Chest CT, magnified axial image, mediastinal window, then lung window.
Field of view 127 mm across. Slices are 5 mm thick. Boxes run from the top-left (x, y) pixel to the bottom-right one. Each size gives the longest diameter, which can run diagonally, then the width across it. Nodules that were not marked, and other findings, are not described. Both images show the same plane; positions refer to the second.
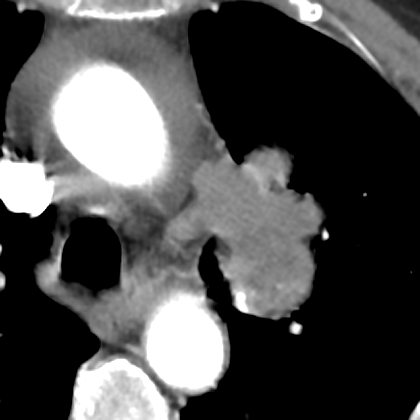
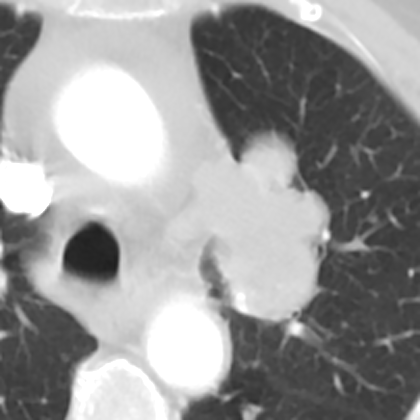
Description: A solid mass is seen in the lung, against the mediastinum or hilum; it measures about 56 x 42 mm on this slice. It is dense throughout, with no ground-glass part. On the soft-tissue window it remains visible, about 50 HU. Location on the image: (187, 137) to (328, 323).
Conclusion: Solid mass in the lung, 56 mm.